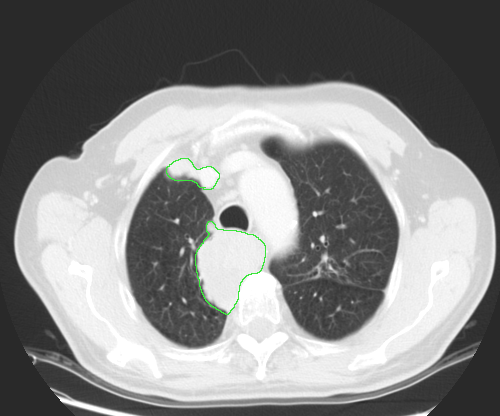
CT of the chest, contrast-enhanced, transverse slice at the level of the upper lung zones, lung window.
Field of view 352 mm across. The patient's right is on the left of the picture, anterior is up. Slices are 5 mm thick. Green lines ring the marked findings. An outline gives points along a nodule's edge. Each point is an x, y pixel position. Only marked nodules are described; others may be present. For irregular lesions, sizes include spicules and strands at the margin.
Description: At least two lesions are seen on this slice. (1) Group of merging nodules or irregular mass, 37 by 18 mm, in the right upper zone, anterior, outline 167,168 167,172 171,177 175,179 192,179 200,186 206,187 204,188 212,187 218,177 218,174 210,167 196,170 187,159 176,161. (2) Solid mass, 66 by 50 mm, in the right upper lung, against the mediastinum or hilum, outline 209,222 207,230 210,234 196,255 197,271 206,299 227,313 237,298 241,279 246,274 260,269 264,246 252,235 217,230.
Impression: Multiple pulmonary lesions in the right lung, up to 66 mm here.